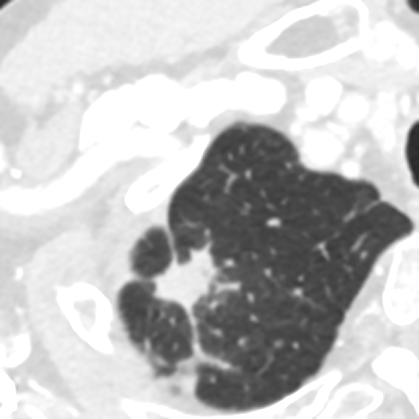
CT of the chest, series of six magnified axial images, cranial to caudal, lung window (level -550, width 1400 HU).
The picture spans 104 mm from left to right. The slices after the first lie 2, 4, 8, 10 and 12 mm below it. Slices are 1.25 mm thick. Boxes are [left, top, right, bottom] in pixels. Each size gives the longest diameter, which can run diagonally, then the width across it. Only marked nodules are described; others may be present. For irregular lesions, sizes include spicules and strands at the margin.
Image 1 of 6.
A solid nodule is seen in the lung; it measures about 16 by 11 mm on this slice. Position: [157, 250, 214, 308].
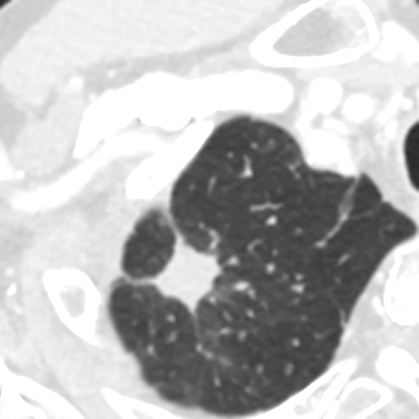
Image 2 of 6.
There is a solid nodule in the lung, measuring about 17 by 16 mm. It is of uniform soft-tissue density and hides the vessels within it. It lies within [154, 240, 216, 307].
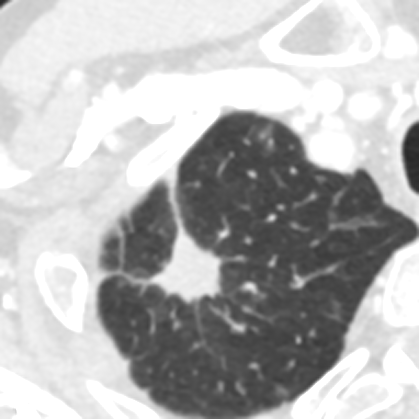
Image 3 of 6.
There is a solid nodule in the lung, measuring about 17 by 16 mm. It lies within [154, 240, 216, 307].
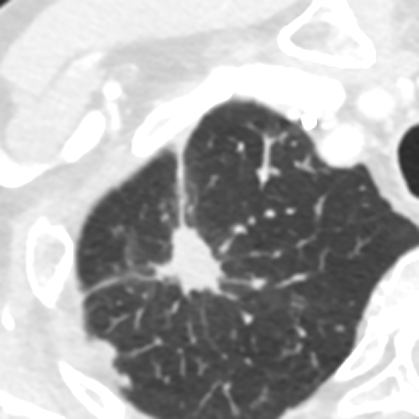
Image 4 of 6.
There is a solid nodule in the lung, measuring about 19 by 14 mm. Position: [158, 228, 221, 294].
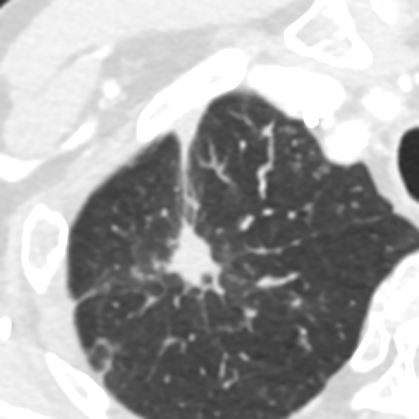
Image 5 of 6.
There is a solid nodule in the lung, measuring about 15 by 12 mm. Position: [169, 226, 216, 283].
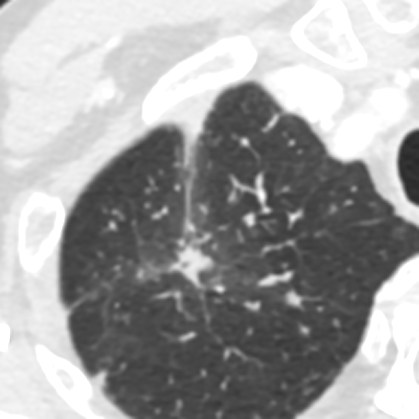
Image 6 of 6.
This slice shows a solid nodule of about 8 by 6 mm in the lung. Its bounding box is [182, 250, 207, 279].
Impression: Solid nodule in the lung, up to 19 mm on these images.